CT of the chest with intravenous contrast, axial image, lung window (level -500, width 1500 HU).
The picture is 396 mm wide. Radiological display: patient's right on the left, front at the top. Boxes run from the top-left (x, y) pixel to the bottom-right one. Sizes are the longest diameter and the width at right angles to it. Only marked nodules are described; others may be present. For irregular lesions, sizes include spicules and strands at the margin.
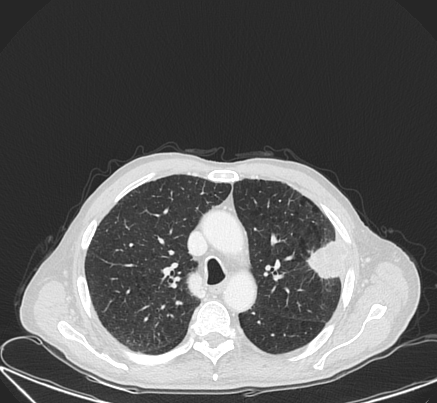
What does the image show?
This slice shows a solid mass of about 53 by 39 mm in the upper zone of the left lung, in contact with the chest wall pleura.
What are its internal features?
It is dense throughout, with no ground-glass part.
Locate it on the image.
It lies within (306, 231) to (348, 289).